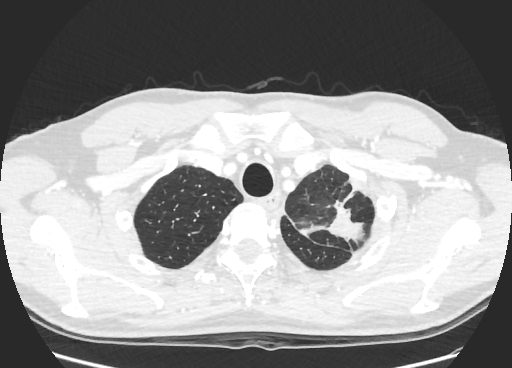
Chest CT, series of seven axial images, cranial to caudal, lung window.
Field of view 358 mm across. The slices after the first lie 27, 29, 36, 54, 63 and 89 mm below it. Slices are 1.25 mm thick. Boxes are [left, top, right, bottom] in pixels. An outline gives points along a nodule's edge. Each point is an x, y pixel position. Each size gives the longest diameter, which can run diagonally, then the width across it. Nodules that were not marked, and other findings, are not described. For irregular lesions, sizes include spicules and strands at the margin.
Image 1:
Solid nodule in the left lung, about 30 x 24 mm. Location on the image: [327, 201, 361, 239].
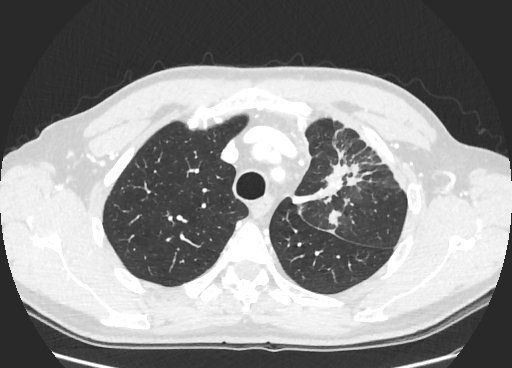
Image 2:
There are two pulmonary lesions on this slice. (1) 12 x 8 mm solid nodule in the left lung, away from the chest wall, within [330, 209, 340, 226]. (2) 53 x 28 mm solid mass in the left lung, within [293, 150, 360, 204].
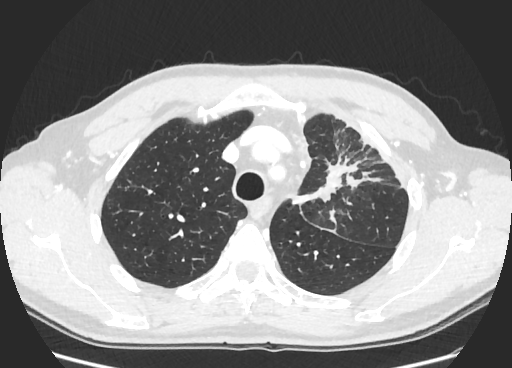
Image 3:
Two lesions are seen on this slice. (1) 54 x 22 mm solid mass in the left lung, within [293, 163, 366, 205]. (2) 11 x 4 mm solid nodule in the left lung, within [330, 210, 336, 224].
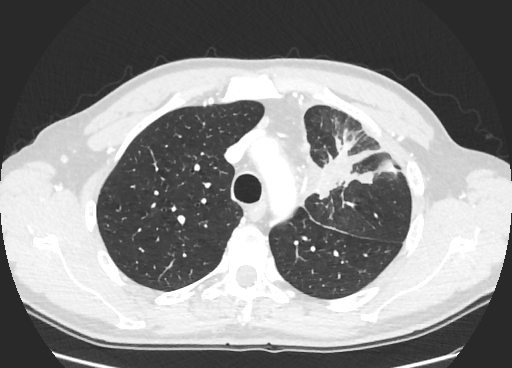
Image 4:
This slice shows a solid mass of about 50 x 39 mm in the left lung. It lies within [315, 138, 374, 199].
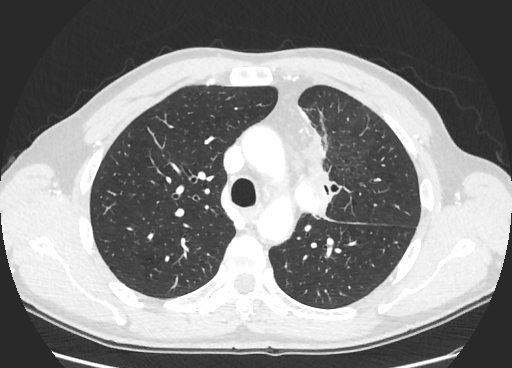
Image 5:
An elongated, band-like lesion is seen in the left lung; it measures about 59 x 18 mm on this slice. It lies within [304, 133, 331, 216].
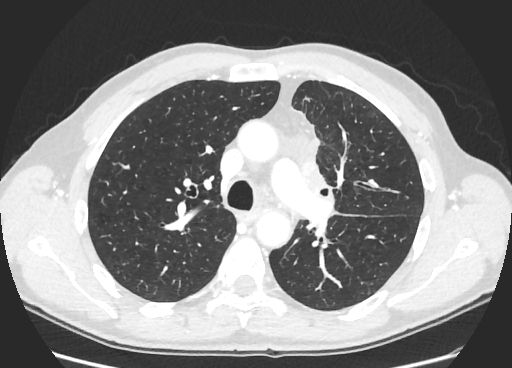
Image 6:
This slice shows a solid mass of about 47 x 16 mm in the left lung. Its edge follows 315,139 312,152 308,161 306,181 309,188 316,195 324,197 332,203 333,197 331,194 331,189 325,183 320,170 314,161 315,153 319,141.
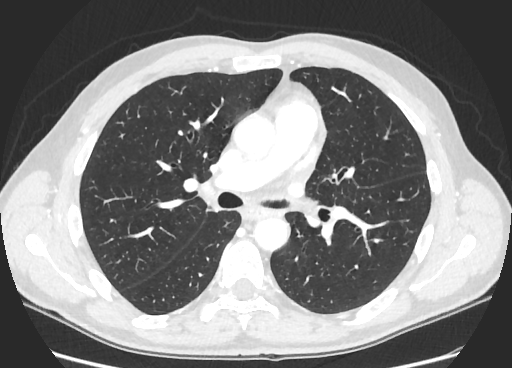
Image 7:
No marked nodule on this slice.
IMPRESSION: These slices show multiple lesions in the left lung.